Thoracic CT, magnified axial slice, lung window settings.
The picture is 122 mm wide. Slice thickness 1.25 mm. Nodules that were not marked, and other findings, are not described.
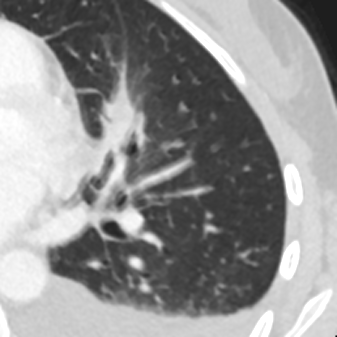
On this image: Solid mass in the lung, about 3.2 x 1.4 cm.